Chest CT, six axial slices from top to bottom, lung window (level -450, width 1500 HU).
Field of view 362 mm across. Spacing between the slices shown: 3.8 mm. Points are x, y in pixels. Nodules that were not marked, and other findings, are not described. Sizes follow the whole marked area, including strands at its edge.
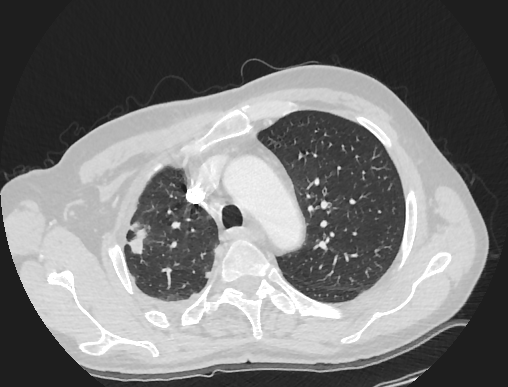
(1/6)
Two nodules are seen on this slice. (1) Solid pulmonary nodule, 21 x 13 mm, in the right upper lobe, at (136, 245). (2) Pulmonary nodule, 5 mm, in the upper zone of the right lung, posterior, at (208, 273).
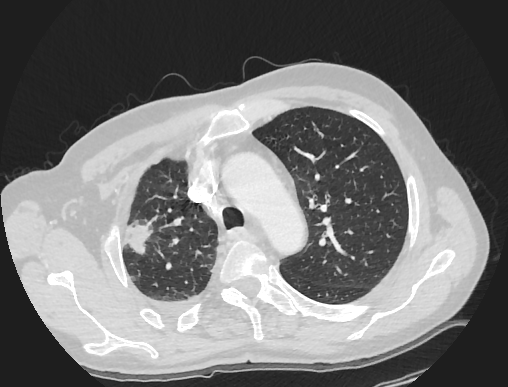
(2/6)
This slice shows a solid pulmonary nodule of about 26 x 23 mm in the right upper lobe. Position: (136, 236).
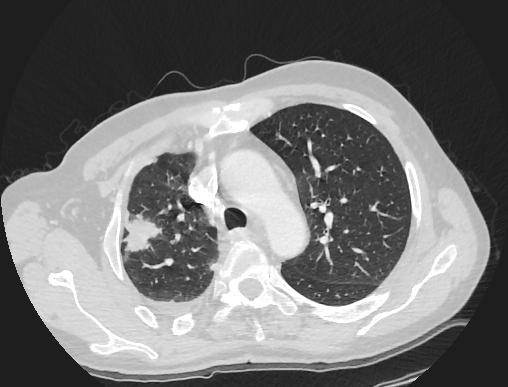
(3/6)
Solid lung mass in the right upper lobe, about 31 x 26 mm. Position: (140, 232).
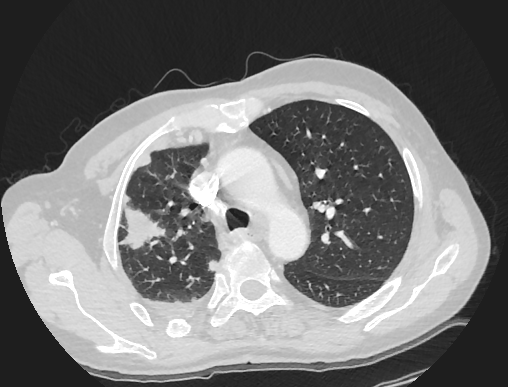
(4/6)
At least two lesions are seen on this slice. (1) 40 x 31 mm irregular mass or group of merging nodules in the right upper lobe, at (141, 229). (2) 9 x 6 mm solid pulmonary nodule in the mid zone of the right lung, posterior, at (213, 265).
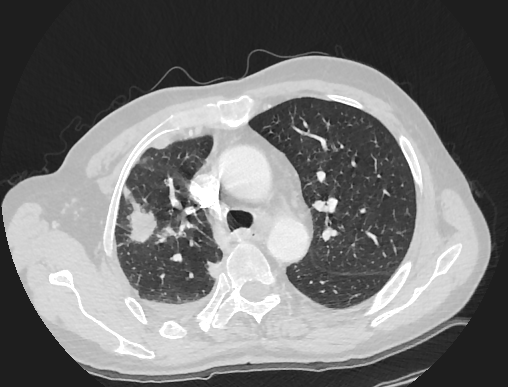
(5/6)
At least two lesions are seen on this slice. (1) 42 x 23 mm irregular mass or group of merging nodules in the right upper lobe, at (143, 224). (2) 14 x 11 mm solid pulmonary nodule in the right mid lung, posteriorly, at (213, 267).
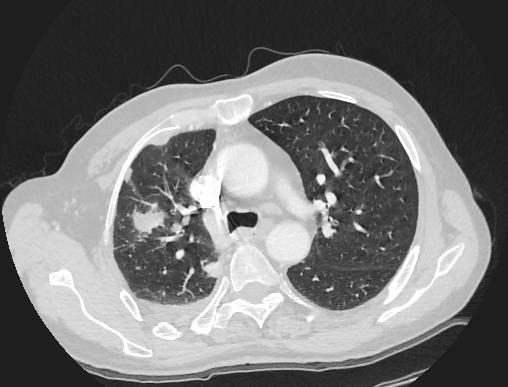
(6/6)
There are three pulmonary nodules on this slice. (1) 12 x 4 mm pulmonary nodule in the right lung, in contact with the chest wall pleura, at (128, 176). (2) 26 x 18 mm solid pulmonary nodule in the right upper lobe, at (144, 222). (3) 14 x 11 mm solid pulmonary nodule in the mid zone of the right lung, posteriorly, at (212, 269).
Conclusion: Multiple pulmonary lesions in the right lung.